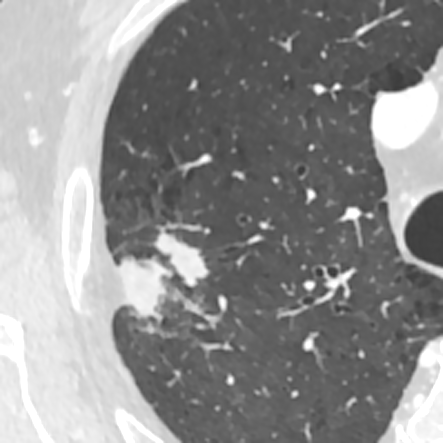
Chest CT, targeted axial slice, lung window settings.
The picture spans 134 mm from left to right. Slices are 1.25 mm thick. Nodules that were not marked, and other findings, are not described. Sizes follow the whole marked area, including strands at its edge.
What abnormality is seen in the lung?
There is a solid mass in the lung, measuring about 31 x 28 mm. It is larger on the slices below.